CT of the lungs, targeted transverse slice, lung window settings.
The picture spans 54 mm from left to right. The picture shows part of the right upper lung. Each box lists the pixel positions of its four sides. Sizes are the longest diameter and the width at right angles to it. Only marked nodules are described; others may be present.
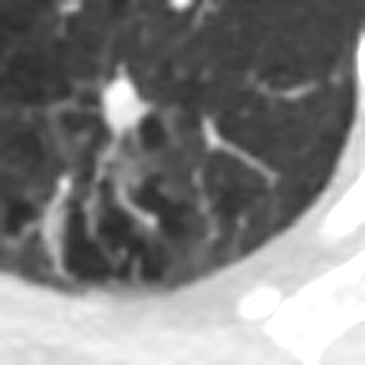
Solid lung nodule in the right upper lung, away from the chest wall, about 0.9 x 0.7 cm. It is dense throughout, with no ground-glass part. Its bounding box is left=106, top=81, right=151, bottom=139.